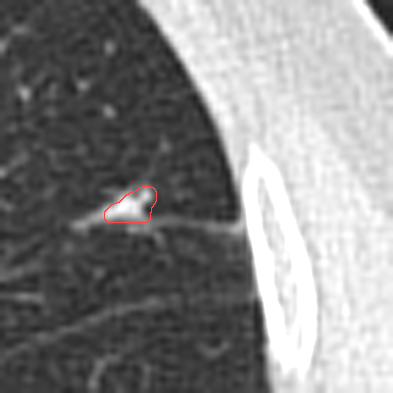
CT of the lungs, magnified transverse slice, lung window (level -550, width 1400 HU).
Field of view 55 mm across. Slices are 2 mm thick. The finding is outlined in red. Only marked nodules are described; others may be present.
FINDINGS: Solid nodule in the lung, about 8 by 4 mm.
Impression: Solid nodule in the lung, 8 mm.